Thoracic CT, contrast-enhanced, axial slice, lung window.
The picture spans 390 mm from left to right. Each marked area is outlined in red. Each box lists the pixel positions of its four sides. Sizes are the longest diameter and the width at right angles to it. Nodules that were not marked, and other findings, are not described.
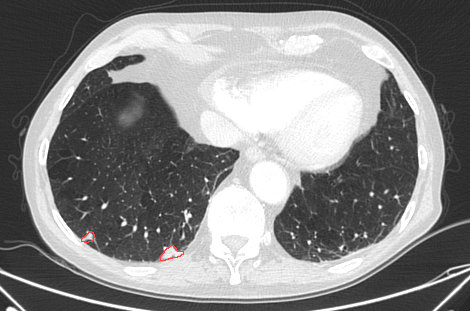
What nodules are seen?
This slice shows two pulmonary nodules. (1) 11 x 6 mm nodule in the lower zone of the right lung, posteriorly, in contact with the chest wall pleura, within left=82, top=232, right=93, bottom=241. (2) 19 x 10 mm solid nodule in the right lower lobe, posterior, within left=161, top=246, right=182, bottom=259.